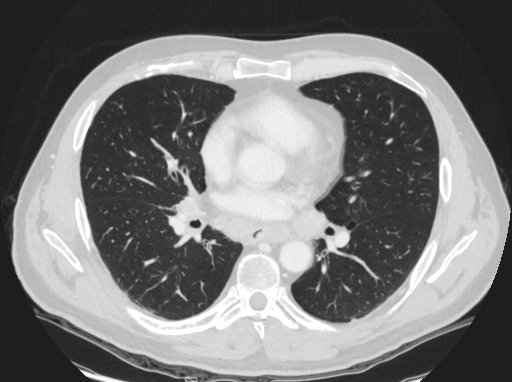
CT of the lungs, axial image, lung window settings.
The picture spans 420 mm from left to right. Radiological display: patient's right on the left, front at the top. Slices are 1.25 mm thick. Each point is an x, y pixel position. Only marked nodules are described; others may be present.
FINDINGS: A solid mass is seen in the right mid zone; it measures about 16 x 15 mm on this slice. Location on the image: (190, 206).